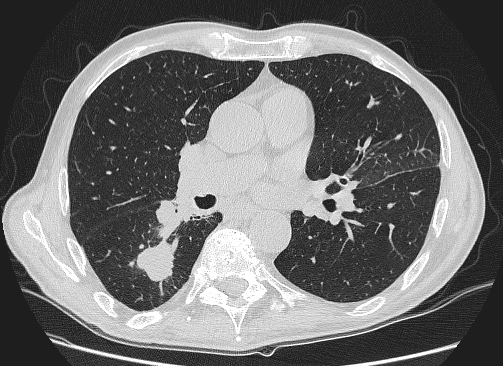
CT of the lungs, series of six axial images, cranial to caudal, lung window settings.
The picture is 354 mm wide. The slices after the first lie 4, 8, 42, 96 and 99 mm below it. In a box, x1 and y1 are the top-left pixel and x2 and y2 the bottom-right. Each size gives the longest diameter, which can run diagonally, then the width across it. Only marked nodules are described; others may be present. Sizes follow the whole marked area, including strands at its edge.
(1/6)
This slice shows a group of merging nodules or irregular mass of about 58 x 28 mm in the mid zone of the right lung, posterior. It lies within x1=137 y1=202 x2=180 y2=283.
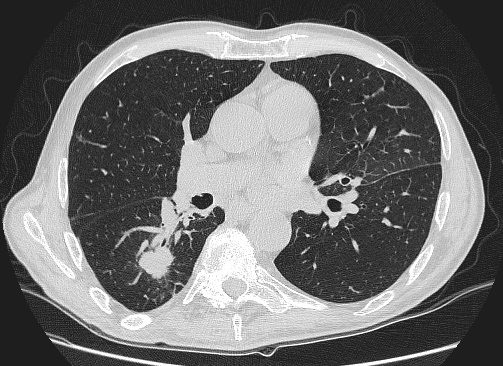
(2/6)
Two nodules are seen on this slice. (1) 26 x 24 mm solid lung nodule in the right mid zone, posteriorly, within x1=139 y1=246 x2=175 y2=280. (2) 27 x 12 mm solid lung nodule in the right mid zone, posteriorly, within x1=161 y1=197 x2=178 y2=234.
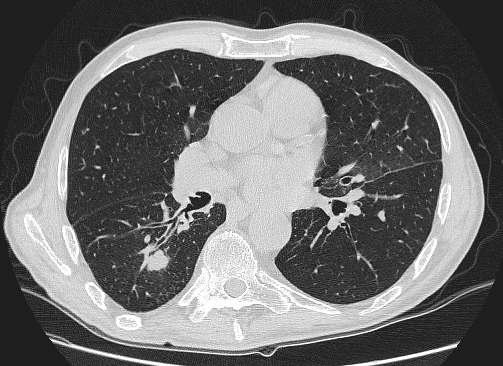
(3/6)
This slice shows a solid lung nodule of about 19 x 14 mm in the right mid zone, posteriorly. It lies within x1=148 y1=249 x2=170 y2=271.
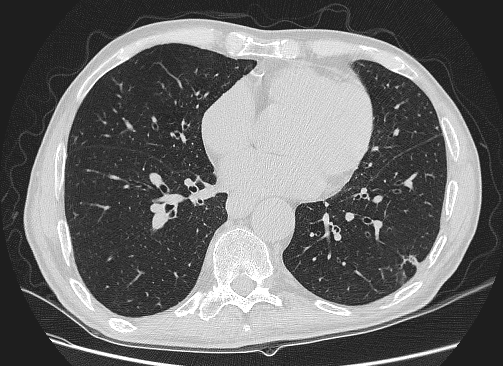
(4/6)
This slice shows a solid lung nodule of about 10 x 7 mm in the left lung, posterior. Position: x1=405 y1=255 x2=419 y2=265.
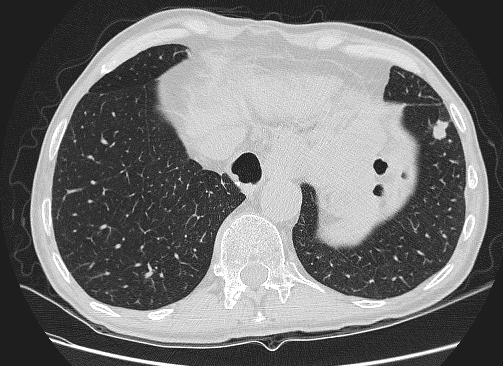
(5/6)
This slice shows a solid lung nodule of about 15 x 11 mm in the left lower lung, anteriorly, against the costal pleura. Position: x1=432 y1=120 x2=448 y2=139.
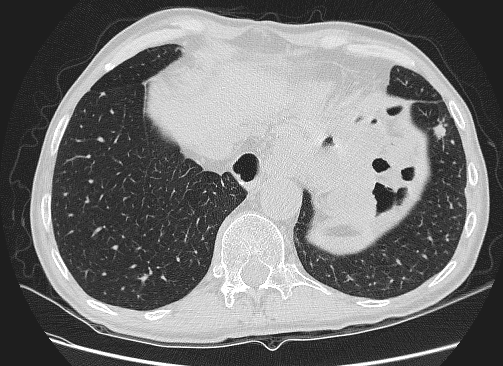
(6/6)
Solid lung nodule in the left lower lung, anteriorly, about 12 x 9 mm. Position: x1=434 y1=123 x2=445 y2=139.
Conclusion: Multiple pulmonary lesions in both lungs.